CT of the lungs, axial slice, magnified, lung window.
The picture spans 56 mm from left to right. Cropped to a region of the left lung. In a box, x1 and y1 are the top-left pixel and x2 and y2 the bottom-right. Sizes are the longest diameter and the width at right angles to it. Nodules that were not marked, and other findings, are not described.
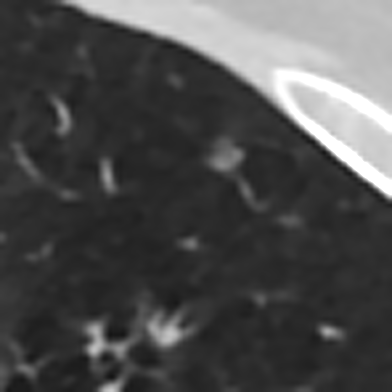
On this image: Lung nodule in the left lung, subpleural, about 6 mm. Its bounding box is x1=212 y1=138 x2=248 y2=174.
Summary: Lung nodule in the left lung, 6 mm.